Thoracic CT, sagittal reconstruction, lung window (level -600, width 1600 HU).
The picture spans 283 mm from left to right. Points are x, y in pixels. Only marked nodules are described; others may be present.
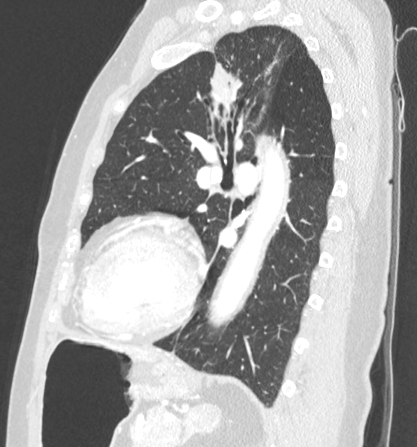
A solid mass is seen in the upper zone; it measures about 2.5 x 1.8 cm on this plane. Position: (225, 85).